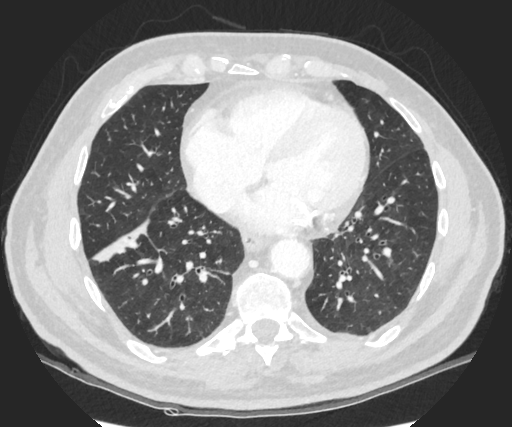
Chest CT with intravenous contrast, axial slice, lung window settings.
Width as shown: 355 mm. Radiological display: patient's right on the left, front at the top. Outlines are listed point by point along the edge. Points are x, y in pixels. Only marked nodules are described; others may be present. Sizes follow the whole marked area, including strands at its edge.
On this image: A band-like opacity is seen in the right lower lobe; it measures about 45 by 11 mm on this slice. It is dense throughout, with no ground-glass part. Its edge follows 147,222 104,249 94,258 100,261 108,259 114,252 124,251 123,248 126,245 135,247 134,239 140,232 145,234 145,225.